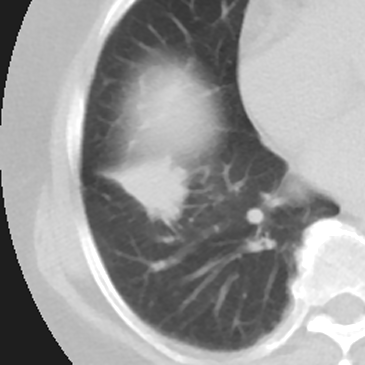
CT of the chest, axial slice, magnified, lung window (level -450, width 1500 HU).
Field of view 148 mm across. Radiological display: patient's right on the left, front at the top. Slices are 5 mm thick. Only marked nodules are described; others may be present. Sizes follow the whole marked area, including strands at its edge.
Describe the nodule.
Solid mass in the lung, about 34 x 25 mm.
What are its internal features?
It is of uniform soft-tissue density and hides the vessels within it.